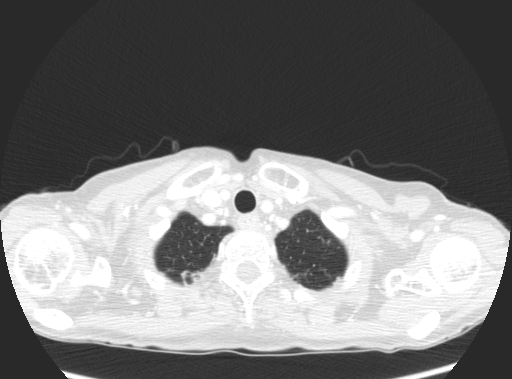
CT of the chest with intravenous contrast, series of six axial images, cranial to caudal, lung window settings.
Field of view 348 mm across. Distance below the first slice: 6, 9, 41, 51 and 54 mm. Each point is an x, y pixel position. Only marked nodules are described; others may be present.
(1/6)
This slice shows two pulmonary nodules. (1) Nodule, 7 by 4 mm, in the upper zone of the right lung, posterior, close to the pleura, at (185, 273). (2) 3 mm nodule in the upper zone of the left lung, at (329, 241).
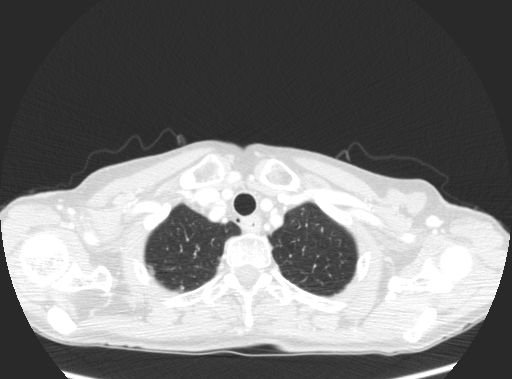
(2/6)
This slice shows three pulmonary nodules. (1) Nodule, 8 by 4 mm, in the right upper zone, posteriorly, abutting the pleura, at (152, 271). (2) Nodule, 4 mm, in the right upper lobe, posterior, at (181, 287). (3) 3 mm nodule in the left upper lung, anterior, subpleural, at (303, 209).
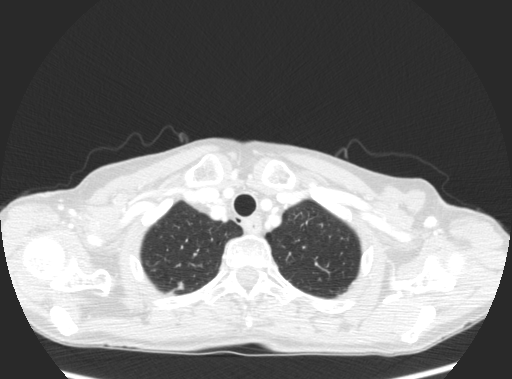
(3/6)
Nodule in the right upper lobe, posterior, about 6 mm. Location on the image: (180, 286).
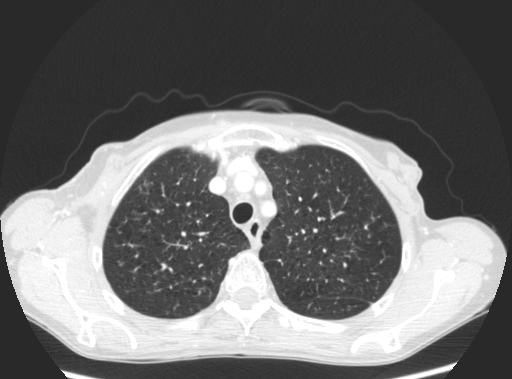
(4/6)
There are two pulmonary nodules on this slice. (1) Nodule, 5 mm, in the right upper lung, subpleural, at (121, 264). (2) Nodule, 3 mm, in the left upper lung, away from the chest wall, at (369, 235).
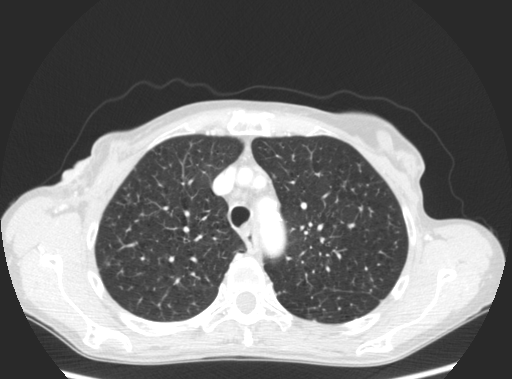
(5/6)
Three nodules are seen on this slice. (1) Nodule, 4 mm, in the left upper zone, posterior, abutting the mediastinal or hilar structures, at (279, 292). (2) Nodule, 6 by 3 mm, in the left upper lung, anterior, away from the chest wall, at (344, 185). (3) 5 by 3 mm nodule in the left upper zone, surrounded by aerated lung, at (361, 209).
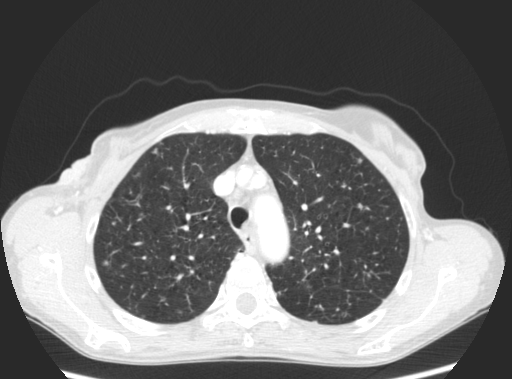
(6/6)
Six nodules are seen on this slice. (1) 5 mm nodule in the right upper zone, close to the pleura, at (106, 262). (2) 3 mm nodule in the upper zone of the right lung, subpleural, at (114, 223). (3) Nodule, 5 mm, in the right upper zone, anteriorly, close to the pleura, at (156, 151). (4) 5 mm nodule in the upper zone of the left lung, anteriorly, surrounded by aerated lung, at (344, 185). (5) Nodule, 4 mm, in the left upper zone, anterior, at (359, 161). (6) Nodule, 5 mm, in the left upper zone, surrounded by aerated lung, at (360, 207).
Impression: Multiple pulmonary nodules in both lungs.